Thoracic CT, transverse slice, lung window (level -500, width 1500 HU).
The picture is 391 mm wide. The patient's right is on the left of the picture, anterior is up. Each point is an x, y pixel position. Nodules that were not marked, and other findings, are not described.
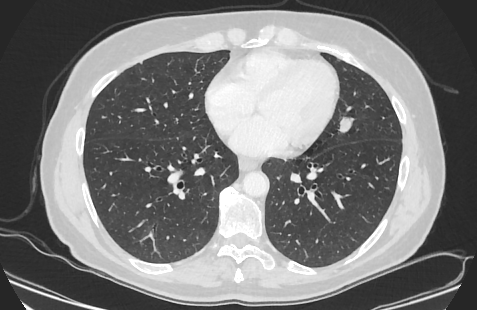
There is a solid nodule in the left lower lung, measuring about 13 x 9 mm. It is of uniform soft-tissue density and hides the vessels within it. Position: (346, 123).